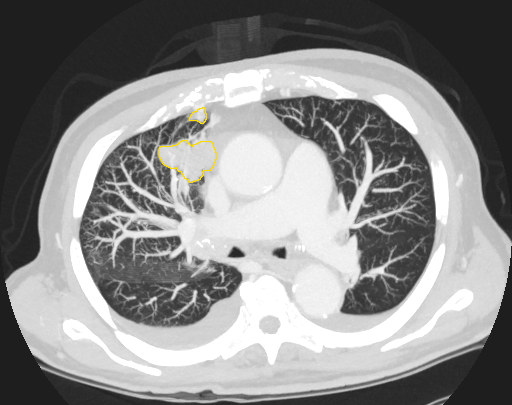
Chest CT with intravenous contrast, 11 mm axial MIP, lung window settings.
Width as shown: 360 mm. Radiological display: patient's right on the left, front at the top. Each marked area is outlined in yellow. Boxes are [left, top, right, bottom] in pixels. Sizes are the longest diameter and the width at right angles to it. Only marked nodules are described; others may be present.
Description: There are two pulmonary lesions on this projection. (1) Solid mass, 4.0 x 3.0 cm, in the right upper lung, anteriorly, within [160, 141, 215, 181]. (2) Solid nodule, 1.2 x 0.9 cm, in the right lung, anteriorly, within [190, 108, 205, 122].
Summary: Two pulmonary lesions in the right lung, the largest 4.0 cm on this projection.